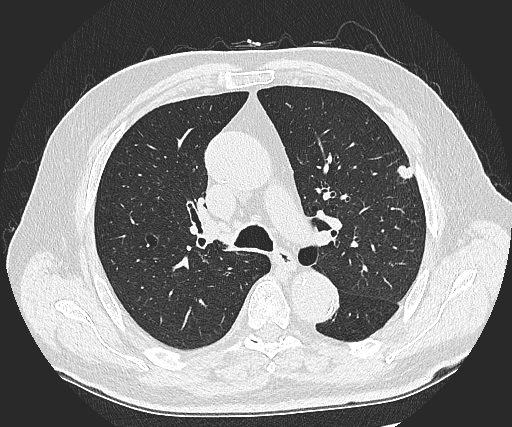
CT of the lungs, transverse slice, lung window (level -550, width 1400 HU).
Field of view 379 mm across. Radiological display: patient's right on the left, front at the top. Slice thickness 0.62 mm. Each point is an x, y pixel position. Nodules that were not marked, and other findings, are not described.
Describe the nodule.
A solid lung nodule is seen in the left lung; it measures about 13 x 10 mm on this slice.
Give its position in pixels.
Location on the image: (405, 172).